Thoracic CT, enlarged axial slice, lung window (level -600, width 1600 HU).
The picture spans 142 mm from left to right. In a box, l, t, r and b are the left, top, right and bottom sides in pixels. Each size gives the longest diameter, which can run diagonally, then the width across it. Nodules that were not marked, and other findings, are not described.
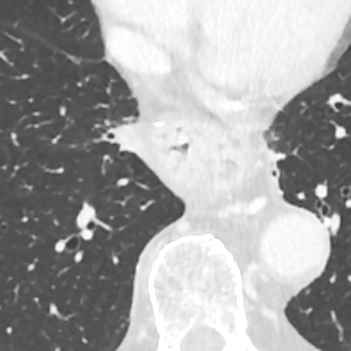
FINDINGS: This slice shows a solid nodule of about 18 x 13 mm in the lung. It lies within l=102, t=124, r=144, b=155.